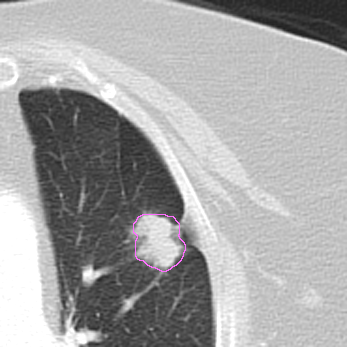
CT of the chest, axial image, magnified, lung window settings.
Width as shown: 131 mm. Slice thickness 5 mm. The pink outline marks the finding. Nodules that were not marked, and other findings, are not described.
FINDINGS: This slice shows a solid nodule of about 22 by 20 mm in the lung, close to the pleura. It is of uniform soft-tissue density and hides the vessels within it.